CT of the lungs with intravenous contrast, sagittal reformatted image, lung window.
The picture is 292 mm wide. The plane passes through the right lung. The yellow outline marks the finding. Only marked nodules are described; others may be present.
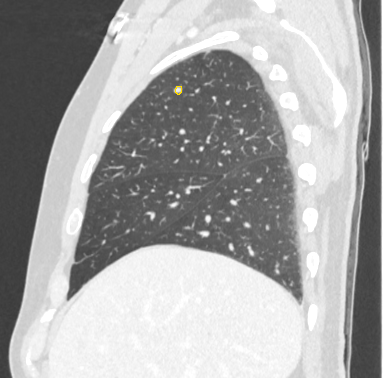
On this image: Nodule in the right upper lobe, about 0.5 x 0.4 cm.
IMPRESSION: 0.5 cm nodule in the right upper lobe.